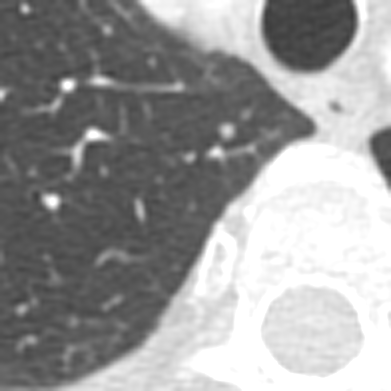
CT of the chest, axial slice, magnified, lung window (level -600, width 1600 HU).
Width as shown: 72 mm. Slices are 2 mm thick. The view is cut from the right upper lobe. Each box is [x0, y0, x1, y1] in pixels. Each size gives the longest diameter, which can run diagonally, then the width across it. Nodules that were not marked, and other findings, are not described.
On this image: This slice shows a nodule of about 3 mm in the right upper lobe. Location on the image: [223, 124, 234, 139].